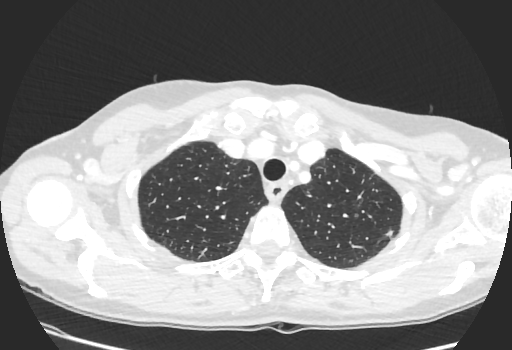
CT of the lungs with intravenous contrast, whole-chest slice followed by magnified views.
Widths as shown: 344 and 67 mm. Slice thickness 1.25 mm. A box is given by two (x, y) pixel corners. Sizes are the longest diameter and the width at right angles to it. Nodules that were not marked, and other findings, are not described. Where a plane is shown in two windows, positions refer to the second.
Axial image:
There is a pulmonary nodule in the left apical lung, posteriorly, against the costal pleura, measuring about 0.5 x 0.3 cm. Location on the image: (386, 231)-(393, 236).
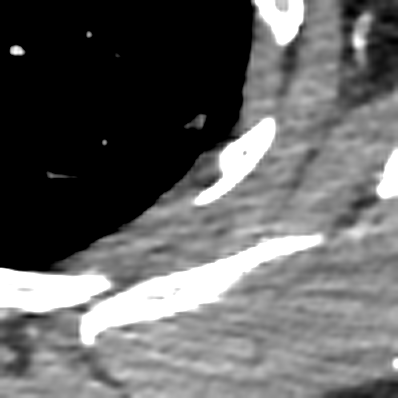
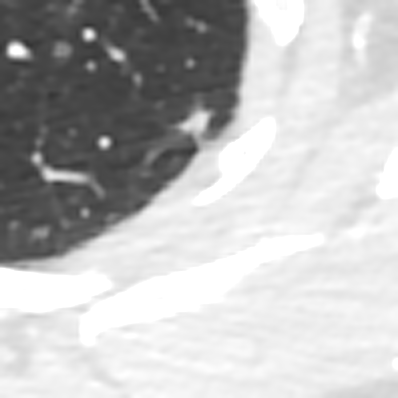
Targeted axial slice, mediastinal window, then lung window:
A pulmonary nodule is seen in the left apical zone, abutting the pleura; it measures about 0.5 x 0.3 cm on this slice. Location on the image: (183, 113)-(212, 135).
Impression: Pulmonary nodule in the apical zone of the left lung, up to 0.5 cm on these images.